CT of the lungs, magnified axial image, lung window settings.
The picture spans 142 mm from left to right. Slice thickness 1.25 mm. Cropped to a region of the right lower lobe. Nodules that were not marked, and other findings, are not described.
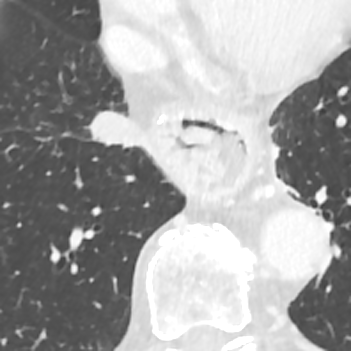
Solid pulmonary nodule in the right lower lobe, about 29 x 15 mm.